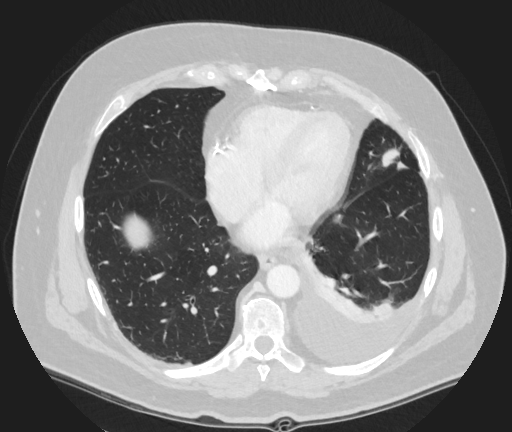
CT of the lungs, contrast-enhanced, axial image, lung window (level -450, width 1500 HU).
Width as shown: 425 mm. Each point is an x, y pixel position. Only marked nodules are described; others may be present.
A solid pulmonary nodule is seen in the lower zone of the left lung, anteriorly; it measures about 1.8 x 1.1 cm on this slice. It is of uniform soft-tissue density and hides the vessels within it. Location on the image: (392, 154).